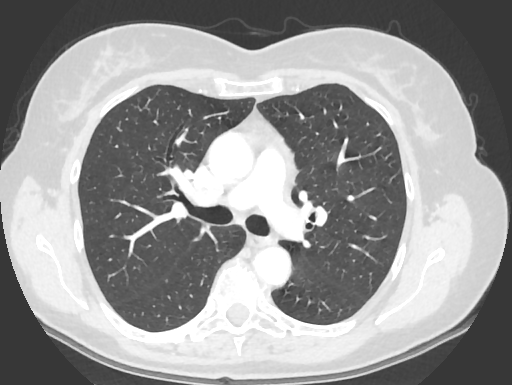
Chest CT with intravenous contrast, axial slice at the level of the middle lung zones, lung window.
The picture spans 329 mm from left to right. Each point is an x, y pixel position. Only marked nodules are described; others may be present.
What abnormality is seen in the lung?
This slice shows a nodule of about 3 mm in the right mid zone, posterior.
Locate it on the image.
Position: (167, 281).